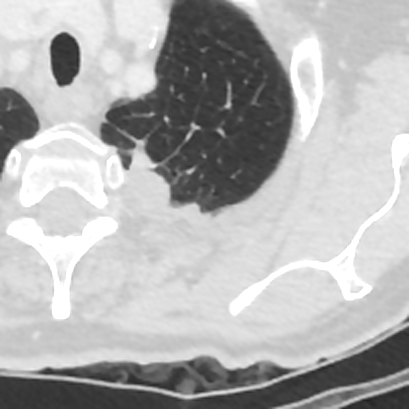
CT of the lungs, eight magnified axial slices from top to bottom, lung window settings.
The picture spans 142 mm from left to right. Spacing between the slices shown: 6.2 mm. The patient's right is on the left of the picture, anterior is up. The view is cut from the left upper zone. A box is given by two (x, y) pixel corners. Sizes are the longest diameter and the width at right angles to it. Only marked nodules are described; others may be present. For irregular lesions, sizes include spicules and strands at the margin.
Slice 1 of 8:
This slice shows a solid mass of about 2.2 x 1.0 cm in the left upper lung. It is larger on the slices below. Position: (128, 152)-(169, 205).
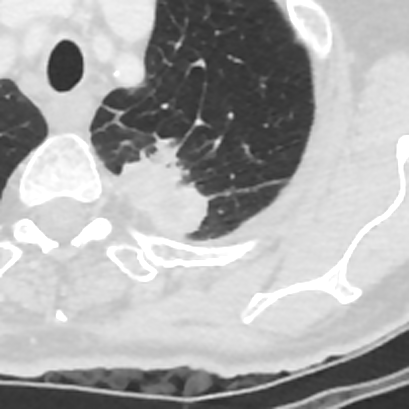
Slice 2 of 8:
At this level it is about 3.6 x 3.0 cm. Location on the image: (115, 142)-(208, 242).
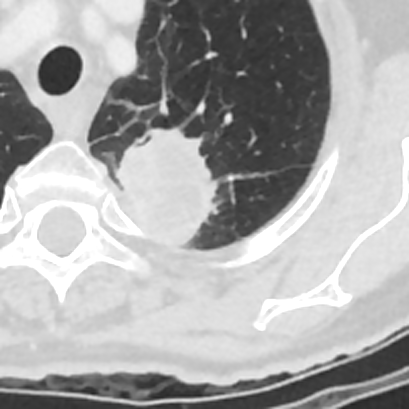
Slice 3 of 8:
At this level it is about 4.2 x 3.2 cm. It is dense throughout, with no ground-glass part. It lies within (119, 130)-(216, 246).
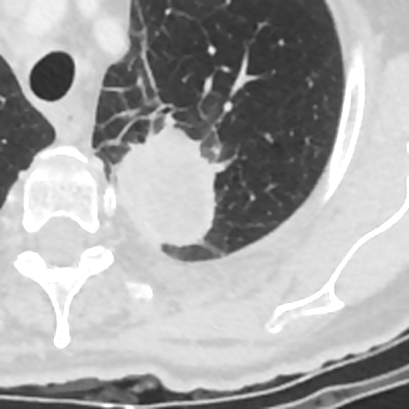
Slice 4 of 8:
About 4.3 x 3.4 cm here. Location on the image: (117, 126)-(214, 247).
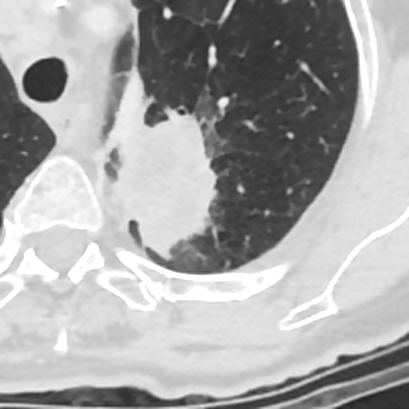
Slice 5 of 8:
It measures about 5.0 x 3.6 cm on this slice. It lies within (115, 114)-(214, 256).
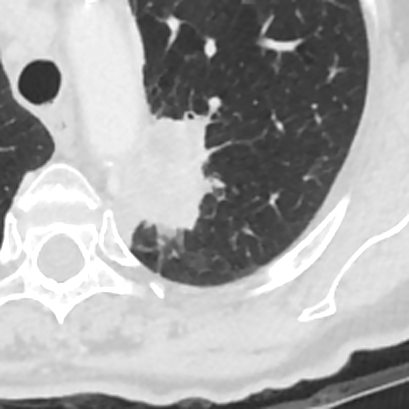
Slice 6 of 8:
At this level it is about 4.2 x 3.7 cm. Location on the image: (121, 117)-(212, 230).
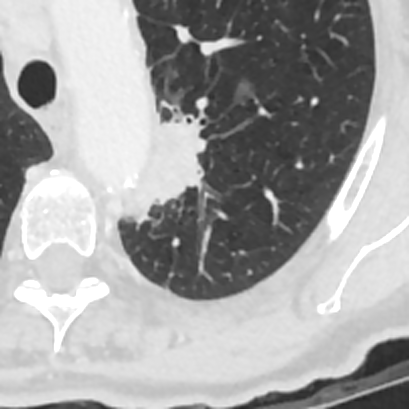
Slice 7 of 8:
At this level it is about 4.0 x 2.4 cm. It is larger on the slices above. Its bounding box is (126, 122)-(205, 214).
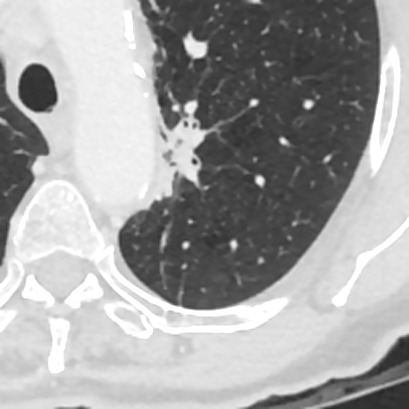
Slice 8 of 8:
About 2.9 x 1.6 cm here. This slice passes near its lower edge. Location on the image: (150, 126)-(203, 199).
Conclusion: Solid mass in the left upper lung, up to 5.0 cm on these images. A lung mass over 3 cm is treated as cancer until proven otherwise and usually needs PET/CT and tissue sampling.